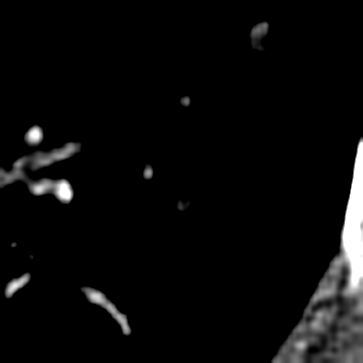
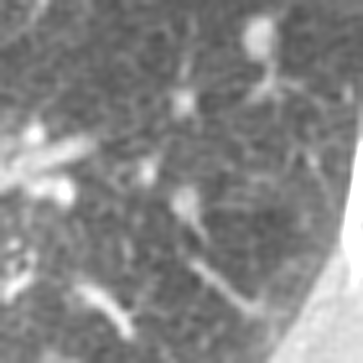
CT of the chest, axial image, magnified, shown in a soft-tissue window and a lung window.
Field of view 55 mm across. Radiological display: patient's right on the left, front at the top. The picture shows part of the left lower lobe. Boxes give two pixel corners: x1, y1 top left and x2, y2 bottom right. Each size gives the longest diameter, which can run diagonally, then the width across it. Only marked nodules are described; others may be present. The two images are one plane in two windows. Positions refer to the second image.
- Findings: There are two pulmonary nodules on this slice. (1) Nodule, 5 mm, in the left lower lobe, surrounded by aerated lung, within x1=171 y1=189 x2=201 y2=222. (2) Nodule, 7 x 5 mm, in the left lung, within x1=244 y1=16 x2=279 y2=61.
- Impression: Multiple pulmonary nodules, up to 7 mm here.